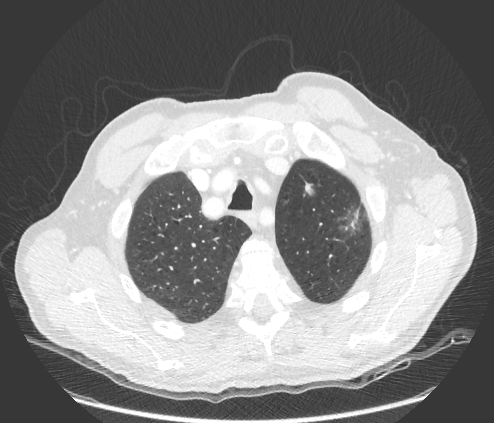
CT of the chest with intravenous contrast, axial image, lung window settings.
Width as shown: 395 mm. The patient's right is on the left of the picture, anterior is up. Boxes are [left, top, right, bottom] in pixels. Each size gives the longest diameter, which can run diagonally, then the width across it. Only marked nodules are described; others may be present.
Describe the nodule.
There is a solid lung nodule in the left upper lobe, anteriorly, surrounded by aerated lung, measuring about 9 by 5 mm.
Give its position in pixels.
Its bounding box is [306, 184, 312, 194].